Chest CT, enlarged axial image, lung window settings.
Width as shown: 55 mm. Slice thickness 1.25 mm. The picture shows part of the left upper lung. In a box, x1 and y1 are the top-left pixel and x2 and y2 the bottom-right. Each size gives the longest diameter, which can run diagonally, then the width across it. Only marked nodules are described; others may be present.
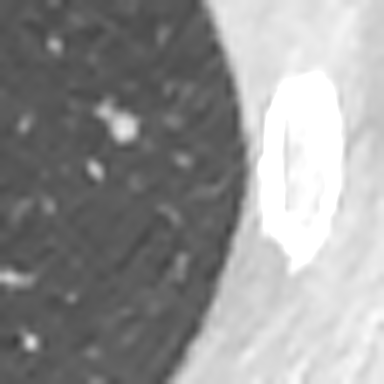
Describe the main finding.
There is a nodule in the upper zone of the left lung, measuring about 0.5 x 0.4 cm.
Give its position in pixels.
It lies within x1=110 y1=117 x2=143 y2=143.